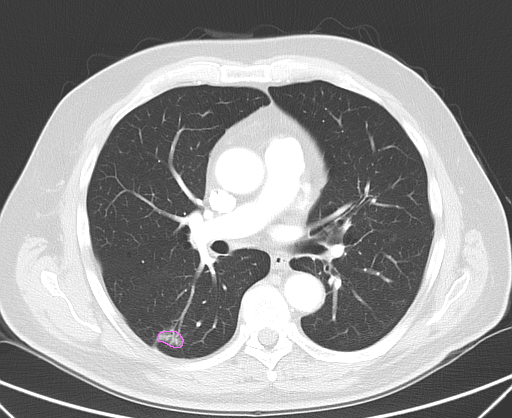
Thoracic CT, axial slice, lung window.
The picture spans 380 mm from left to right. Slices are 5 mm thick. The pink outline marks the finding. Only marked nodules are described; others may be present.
- Findings: A nodule is seen in the mid zone of the right lung, posterior; it measures about 18 by 10 mm on this slice.